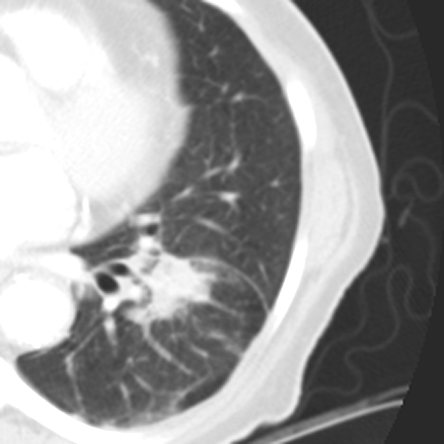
Chest CT, enlarged axial image, lung window settings.
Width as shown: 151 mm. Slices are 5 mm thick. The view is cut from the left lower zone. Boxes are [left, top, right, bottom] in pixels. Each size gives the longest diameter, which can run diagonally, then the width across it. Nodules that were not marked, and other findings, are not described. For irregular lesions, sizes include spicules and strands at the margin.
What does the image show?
Solid mass in the left lower zone, about 35 by 28 mm.
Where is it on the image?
Position: [125, 251, 217, 336].